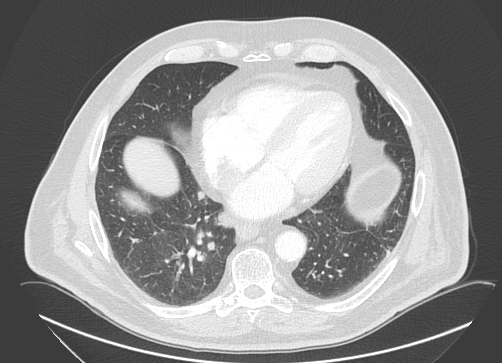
CT of the chest with intravenous contrast, transverse slice, lung window (level -600, width 1600 HU).
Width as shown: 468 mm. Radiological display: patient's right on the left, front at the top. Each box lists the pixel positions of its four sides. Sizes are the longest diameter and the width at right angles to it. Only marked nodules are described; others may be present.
Description: There are two pulmonary nodules on this slice. (1) Solid nodule, 0.9 x 0.8 cm, in the lower zone of the right lung, within left=197, top=191, right=205, bottom=200. (2) Solid nodule, 0.9 x 0.7 cm, in the right lower zone, posterior, surrounded by aerated lung, within left=208, top=241, right=215, bottom=250.
Impression: Multiple pulmonary nodules in the right lung, up to 0.9 cm here.